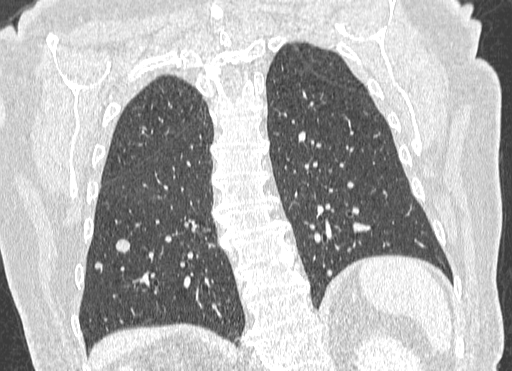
CT of the lungs, contrast-enhanced, coronal reformat, lung window settings.
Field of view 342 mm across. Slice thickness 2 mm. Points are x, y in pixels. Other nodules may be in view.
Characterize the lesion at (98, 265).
Pulmonary nodule in the lower zone of the right lung, about 5 mm.
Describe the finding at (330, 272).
Pulmonary nodule in the basal zone of the left lung, about 6 by 4 mm.
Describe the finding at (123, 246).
Solid pulmonary nodule in the right lower zone, about 11 by 11 mm. It is dense throughout, with no ground-glass part.